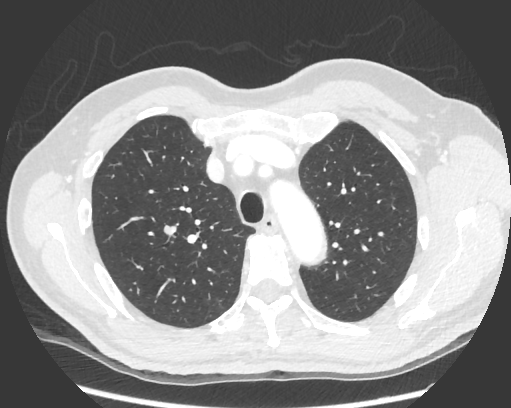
Chest CT, whole-chest slice followed by magnified views.
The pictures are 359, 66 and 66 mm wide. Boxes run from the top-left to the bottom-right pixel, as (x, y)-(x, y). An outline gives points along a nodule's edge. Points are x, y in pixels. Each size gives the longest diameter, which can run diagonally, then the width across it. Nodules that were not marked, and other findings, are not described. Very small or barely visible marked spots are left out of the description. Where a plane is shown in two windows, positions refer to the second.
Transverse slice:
Solid lesion in the right upper lobe, away from the chest wall, about 9 mm. Position: (164, 225)-(176, 235).
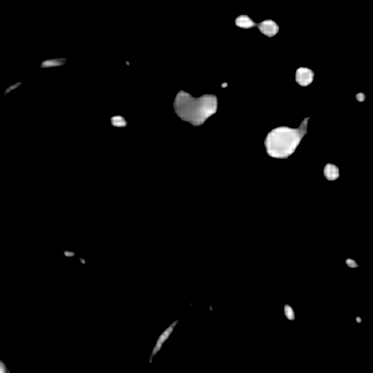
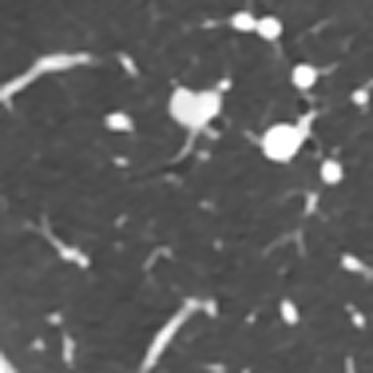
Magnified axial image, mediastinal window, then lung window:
A solid lesion is seen in the lung, away from the chest wall; it measures about 9 mm on this slice. It is of uniform soft-tissue density and hides the vessels within it. Its edge follows (178, 89) (171, 113) (189, 130) (205, 129) (221, 101) (210, 91) (196, 95) (189, 88).
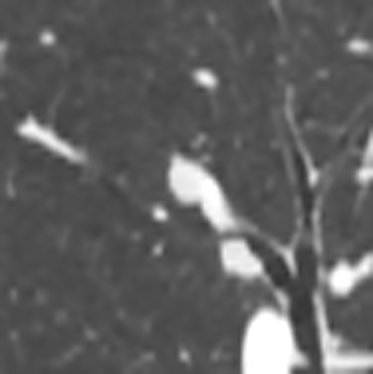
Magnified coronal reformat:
This plane shows a solid lesion of about 8 mm in the lung. Outline: (179, 162) (171, 173) (172, 189) (181, 203) (197, 204) (215, 187) (214, 181) (201, 175) (194, 163).
Conclusion: Solid lesion in the right upper lobe. It has a volume of about 220 mm³ and a craniocaudal extent of 8 mm.